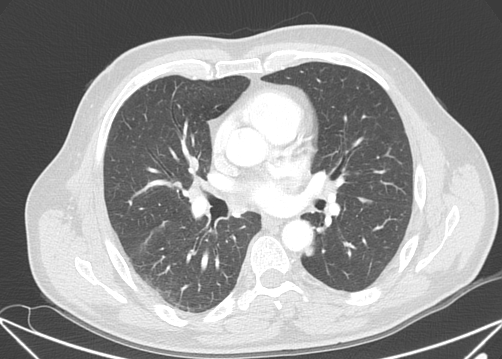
CT of the lungs, contrast-enhanced, axial image, lung window (level -600, width 1600 HU).
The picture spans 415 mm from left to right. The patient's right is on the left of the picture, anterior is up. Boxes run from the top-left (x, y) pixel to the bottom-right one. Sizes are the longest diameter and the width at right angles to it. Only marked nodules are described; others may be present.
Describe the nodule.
Solid lesion in the left mid zone, posterior, about 0.7 x 0.6 cm. This slice passes near its upper edge.
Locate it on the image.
Position: (305, 247) to (313, 255).